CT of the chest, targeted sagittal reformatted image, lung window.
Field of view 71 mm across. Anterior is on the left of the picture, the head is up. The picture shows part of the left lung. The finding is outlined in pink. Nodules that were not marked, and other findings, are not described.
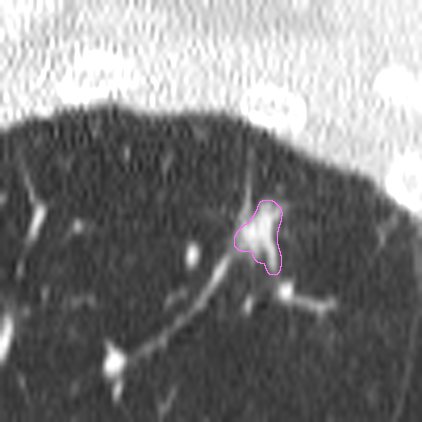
FINDINGS: This plane shows a solid nodule of about 1.2 x 0.8 cm in the left lung.
IMPRESSION: 1.2 cm solid nodule in the left lung.